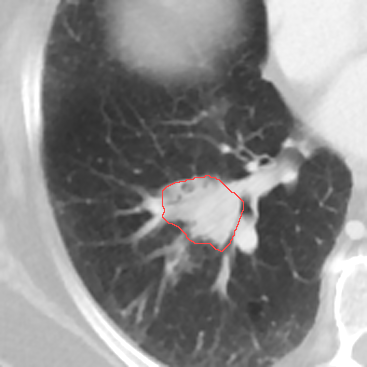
CT of the lungs, enlarged axial image, lung window (level -450, width 1500 HU).
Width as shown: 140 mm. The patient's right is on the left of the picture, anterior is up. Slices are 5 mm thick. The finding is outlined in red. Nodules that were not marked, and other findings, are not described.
- Findings: A solid mass is seen in the lung; it measures about 32 by 24 mm on this slice.